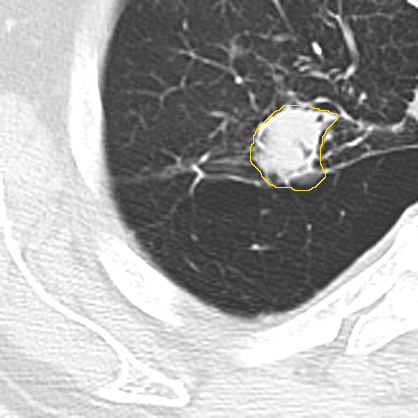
CT of the lungs, targeted axial slice, lung window (level -600, width 1500 HU).
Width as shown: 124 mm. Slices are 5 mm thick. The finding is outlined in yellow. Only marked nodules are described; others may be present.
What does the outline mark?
There is a solid mass in the lung, measuring about 28 x 25 mm.